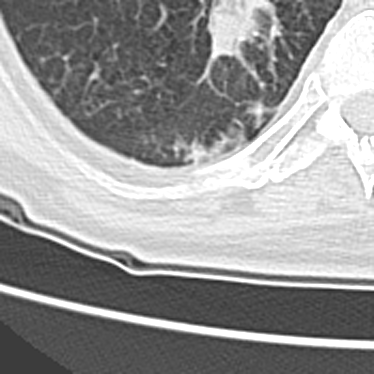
Chest CT, four magnified axial slices from top to bottom, lung window settings.
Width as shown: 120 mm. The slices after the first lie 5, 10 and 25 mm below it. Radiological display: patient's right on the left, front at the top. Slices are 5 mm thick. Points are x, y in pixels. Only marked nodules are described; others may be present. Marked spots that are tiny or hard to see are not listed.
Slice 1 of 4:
This slice shows at least two nodules. (1) 1.2 x 0.7 cm solid nodule, at (200, 153). (2) 0.6 x 0.5 cm nodule, at (259, 111).
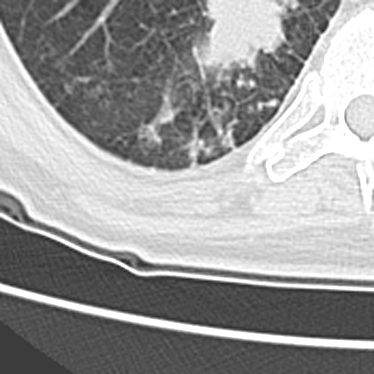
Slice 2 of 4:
At least three nodules are seen on this slice. (1) 0.9 x 0.5 cm solid nodule, at (167, 116). (2) Solid nodule, 0.6 x 0.5 cm, at (197, 147). (3) Solid nodule, 0.5 x 0.4 cm, at (230, 141).
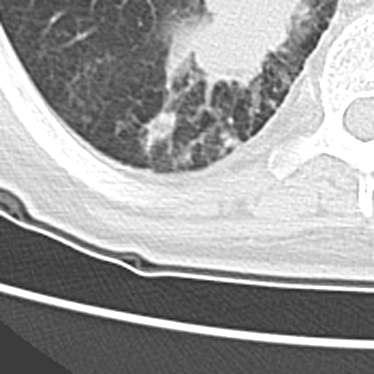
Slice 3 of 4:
At least two nodules are seen on this slice. (1) Solid nodule, 1.6 x 0.8 cm, close to the pleura, at (164, 126). (2) 0.5 x 0.4 cm solid nodule, subpleural, at (232, 144).
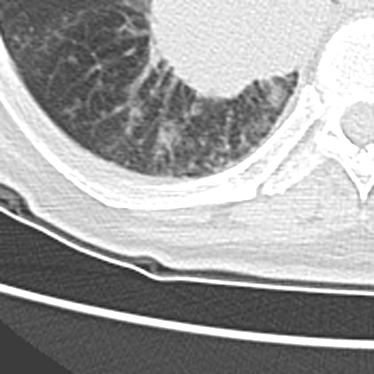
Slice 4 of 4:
This slice shows at least two nodules. (1) Nodule, 0.4 x 0.3 cm, at (135, 113). (2) Solid nodule, 0.7 x 0.7 cm, at (167, 137).
Impression: Multiple pulmonary nodules.